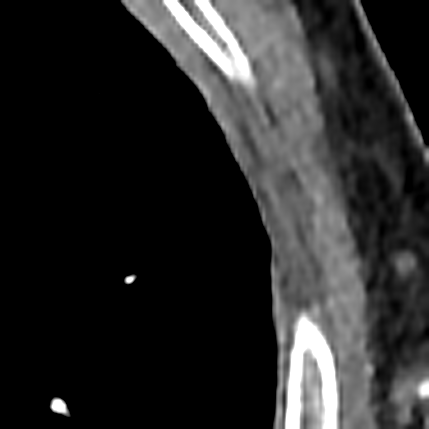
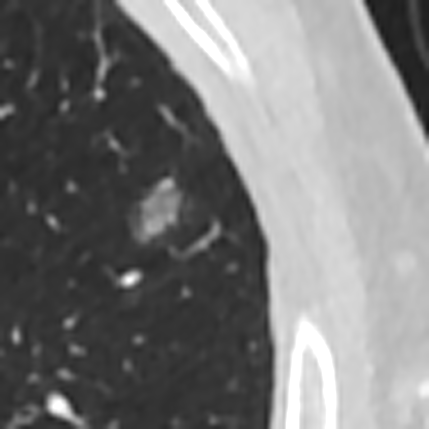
CT of the chest, axial image, magnified, shown in a soft-tissue window and a lung window.
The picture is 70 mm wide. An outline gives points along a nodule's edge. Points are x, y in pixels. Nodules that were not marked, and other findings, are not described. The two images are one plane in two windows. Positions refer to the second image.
This slice shows a nodule of about 10 by 6 mm in the lung, peripheral. Outline: (180, 188) (166, 183) (142, 207) (144, 236) (176, 222).